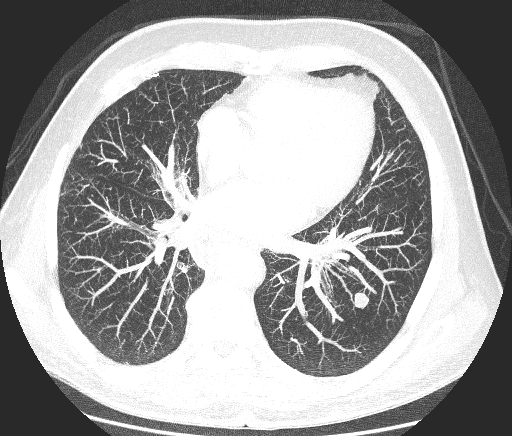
CT of the chest with intravenous contrast, axial MIP over 11 mm, lung window (level -550, width 1400 HU).
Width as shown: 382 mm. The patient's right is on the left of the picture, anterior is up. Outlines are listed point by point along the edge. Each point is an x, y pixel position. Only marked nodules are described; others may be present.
Description: This projection shows a round solid lung nodule of about 13 by 13 mm in the left lung, posteriorly. Its outline runs through 357,293 354,296 354,305 356,308 364,309 369,303 369,298 365,293.
Impression: Left lung: solid lung nodule, 13 mm.